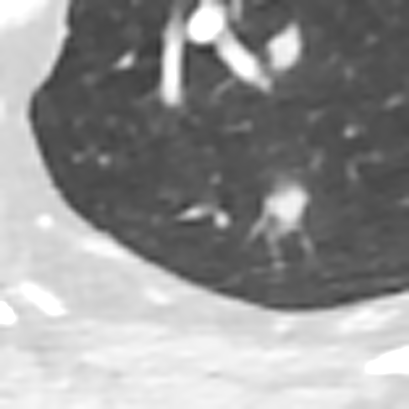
CT of the chest, targeted axial slice, lung window.
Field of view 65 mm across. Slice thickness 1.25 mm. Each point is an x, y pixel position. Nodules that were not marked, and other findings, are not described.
Description: There are two pulmonary nodules on this slice. (1) 9 x 6 mm solid nodule, at (286, 52). (2) Solid nodule, 8 mm, at (289, 209).
IMPRESSION: Two pulmonary nodules, the largest 9 mm on this slice.